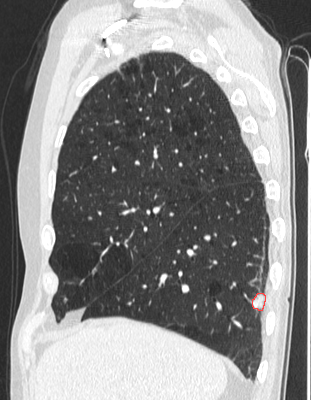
Thoracic CT, contrast-enhanced, sagittal reconstruction, lung window.
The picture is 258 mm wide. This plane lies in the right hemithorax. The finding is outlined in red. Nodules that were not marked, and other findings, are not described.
FINDINGS: There is a solid nodule in the lower zone of the right lung, posteriorly, measuring about 13 x 9 mm. It is dense throughout, with no ground-glass part.
Summary: Solid nodule in the right lower zone, 13 mm.